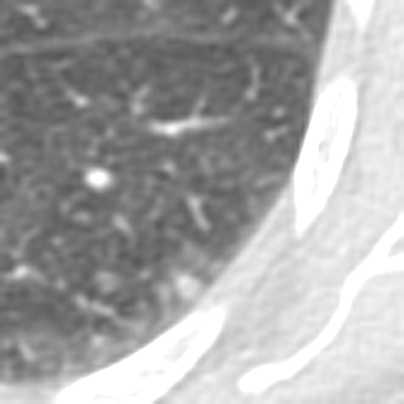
CT of the lungs, enlarged axial slice, lung window.
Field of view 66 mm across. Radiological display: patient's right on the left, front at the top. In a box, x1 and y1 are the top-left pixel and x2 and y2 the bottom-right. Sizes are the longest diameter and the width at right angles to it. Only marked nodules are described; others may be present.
Two nodules are seen on this slice. (1) Nodule, 4 mm, within x1=99 y1=277 x2=120 y2=294. (2) 5 mm nodule, within x1=180 y1=278 x2=207 y2=301.